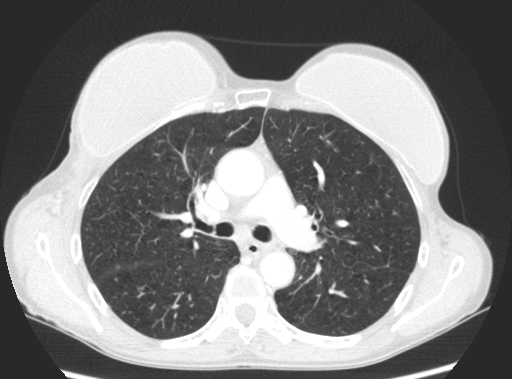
CT of the chest with intravenous contrast, transverse slice through the mid lungs, lung window (level -550, width 1400 HU).
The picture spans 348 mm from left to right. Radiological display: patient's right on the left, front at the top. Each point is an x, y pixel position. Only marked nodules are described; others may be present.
Description: This slice shows six pulmonary nodules. (1) 0.4 x 0.3 cm nodule in the right mid zone, posteriorly, at (115, 297). (2) 0.4 x 0.3 cm nodule in the right mid lung, posteriorly, at (115, 278). (3) Nodule, 0.3 x 0.2 cm, in the mid zone of the right lung, at (118, 267). (4) Nodule, 0.4 x 0.2 cm, in the right mid zone, posteriorly, peripheral, at (124, 311). (5) Nodule, 0.3 x 0.2 cm, in the right mid zone, posteriorly, at (126, 293). (6) 0.3 x 0.2 cm nodule in the mid zone of the right lung, posteriorly, subpleural, at (130, 312).
Impression: Multiple pulmonary nodules in the right lung, up to 0.4 cm here.